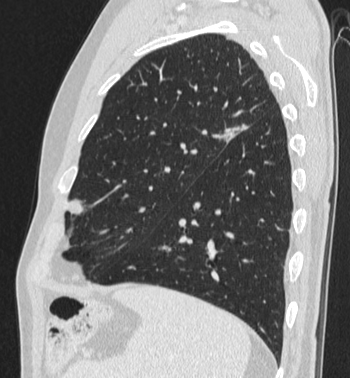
CT of the chest, sagittal reconstruction, lung window settings.
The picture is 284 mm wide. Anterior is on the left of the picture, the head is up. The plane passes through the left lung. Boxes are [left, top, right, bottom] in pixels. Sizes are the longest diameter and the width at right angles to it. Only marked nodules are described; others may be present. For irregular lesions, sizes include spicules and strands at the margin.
Description: At least two nodules are seen on this plane. (1) 17 x 14 mm solid nodule in the left mid lung, anteriorly, within [68, 198, 87, 213]. (2) 22 x 10 mm irregular nodule or cluster of touching nodules in the left lung, posterior, within [224, 124, 248, 140].
Conclusion: Multiple pulmonary nodules, up to 22 mm here.